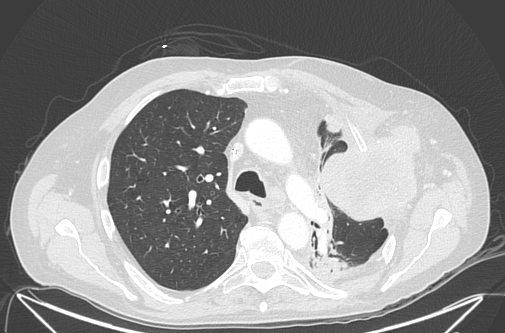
Chest CT, contrast-enhanced, axial image, lung window.
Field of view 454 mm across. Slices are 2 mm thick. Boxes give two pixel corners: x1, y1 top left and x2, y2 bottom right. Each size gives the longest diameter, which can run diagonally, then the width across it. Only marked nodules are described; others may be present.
There is a solid nodule in the left lung, anterior, measuring about 17 x 15 mm. Position: x1=326 y1=116 x2=343 y2=131.